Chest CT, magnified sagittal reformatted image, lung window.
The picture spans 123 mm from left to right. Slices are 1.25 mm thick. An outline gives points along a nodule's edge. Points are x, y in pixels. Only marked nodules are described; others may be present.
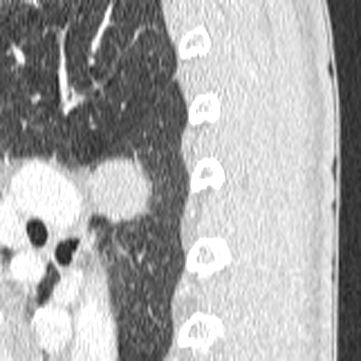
Description: This plane shows a solid nodule of about 2.2 x 1.8 cm in the lung. It is of uniform soft-tissue density and hides the vessels within it. Its outline runs through 103,162 91,179 104,208 113,216 135,216 144,212 148,193 145,189 144,174 138,171 135,163.
Conclusion: Solid nodule in the lung, 2.2 cm.